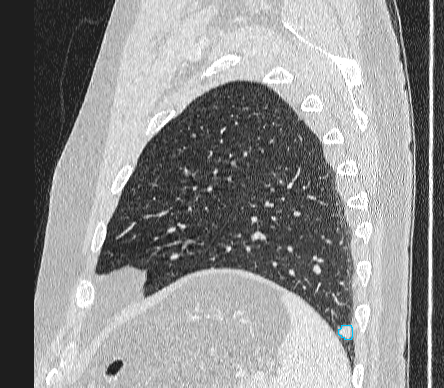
CT of the chest, sagittal reformat, lung window.
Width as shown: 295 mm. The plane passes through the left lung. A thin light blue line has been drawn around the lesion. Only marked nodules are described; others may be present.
A solid nodule is seen in the left lower lobe, posterior; it measures about 1.0 x 0.9 cm on this plane.